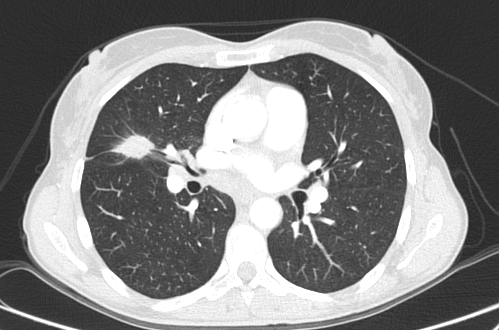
CT of the chest, series of four axial images, cranial to caudal, lung window.
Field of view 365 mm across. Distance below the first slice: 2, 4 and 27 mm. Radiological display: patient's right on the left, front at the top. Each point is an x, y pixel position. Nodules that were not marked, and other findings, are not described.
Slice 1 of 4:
A solid lung mass is seen in the mid zone of the right lung, surrounded by aerated lung; it measures about 31 x 18 mm on this slice. Location on the image: (135, 146).
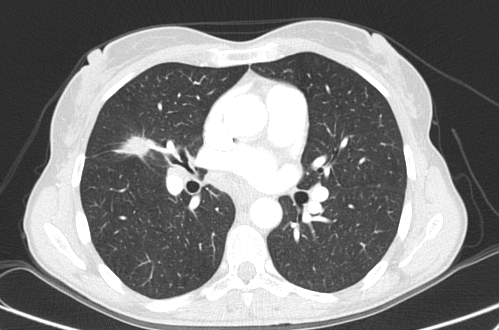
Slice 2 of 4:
It measures about 25 x 16 mm on this slice. Position: (136, 145).
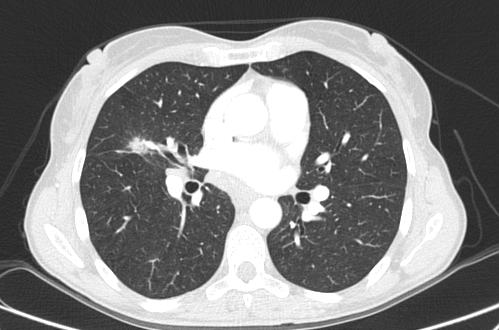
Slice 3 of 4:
It measures about 12 x 11 mm on this slice. Location on the image: (137, 146).
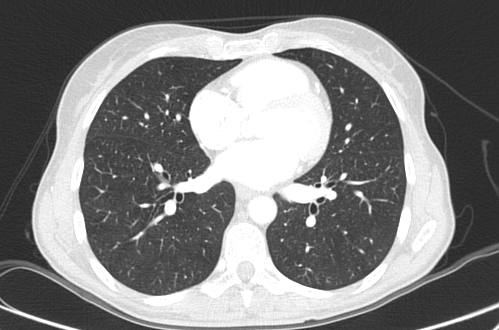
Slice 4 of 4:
No marked nodule on this slice.
Impression: Solid lung mass in the mid zone of the right lung, up to 31 mm on these images.